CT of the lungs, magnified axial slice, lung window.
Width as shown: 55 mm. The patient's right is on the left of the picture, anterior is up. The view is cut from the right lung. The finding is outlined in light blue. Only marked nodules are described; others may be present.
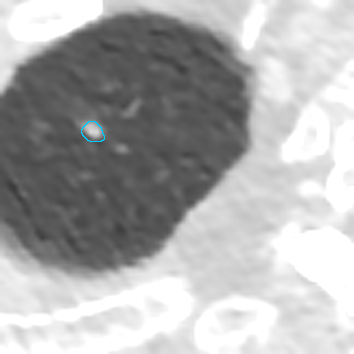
{"findings": "This slice shows a nodule of about 3 mm in the right lung."}